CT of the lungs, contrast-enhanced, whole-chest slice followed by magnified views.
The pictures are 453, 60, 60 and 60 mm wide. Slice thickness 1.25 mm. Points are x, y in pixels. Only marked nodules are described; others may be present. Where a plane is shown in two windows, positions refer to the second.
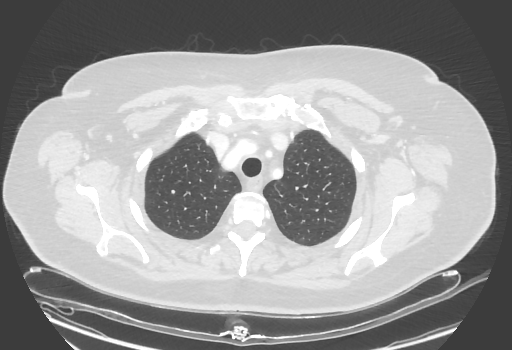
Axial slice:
Nodule in the apical zone of the right lung, away from the chest wall, about 0.4 x 0.4 cm. It lies at (173, 192).
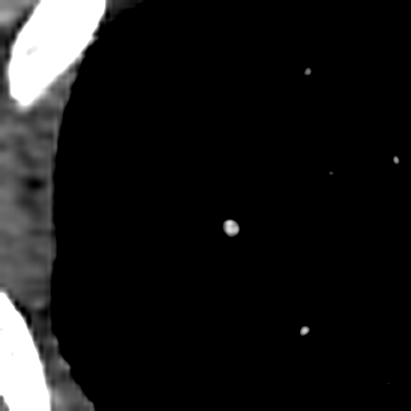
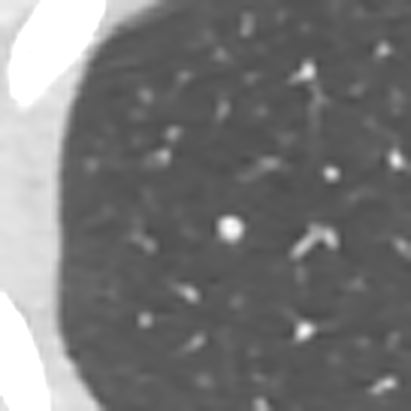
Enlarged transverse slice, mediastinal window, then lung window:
A nodule is seen in the lung, surrounded by aerated lung; it measures about 0.4 x 0.4 cm on this slice. Location on the image: (230, 232).
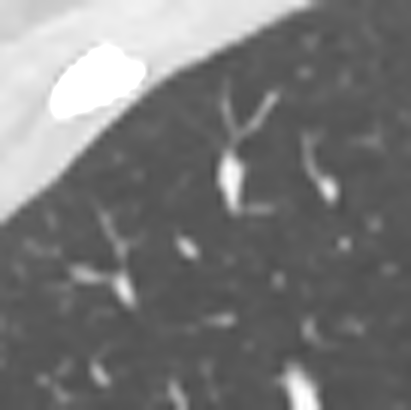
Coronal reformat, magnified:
There is a nodule in the lung, measuring about 0.5 x 0.5 cm. Position: (232, 173).
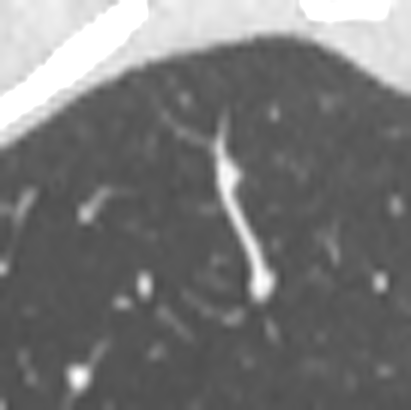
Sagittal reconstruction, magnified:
Nodule in the lung, about 0.5 x 0.4 cm. Location on the image: (230, 174).
Impression: Nodule in the right apical zone. It is 0.4 x 0.4 cm at its widest and spans 5 mm craniocaudally.